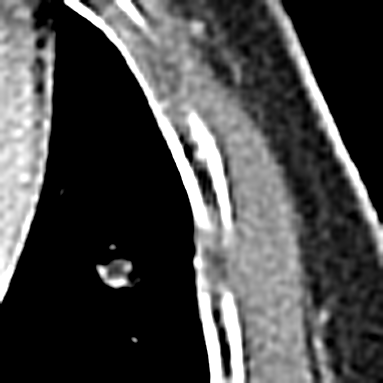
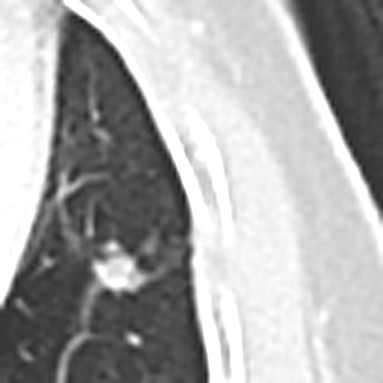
Chest CT, enlarged axial image, shown in a soft-tissue window and a lung window.
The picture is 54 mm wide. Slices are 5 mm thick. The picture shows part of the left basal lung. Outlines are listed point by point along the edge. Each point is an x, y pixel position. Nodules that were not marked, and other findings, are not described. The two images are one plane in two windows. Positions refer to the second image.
On this image: A lung nodule is seen in the left basal lung, close to the pleura; it measures about 9 mm on this slice. Its outline runs through 110,236 89,266 94,282 114,293 134,293 150,274.
Impression: Left basal lung: lung nodule, 8 mm in average diameter.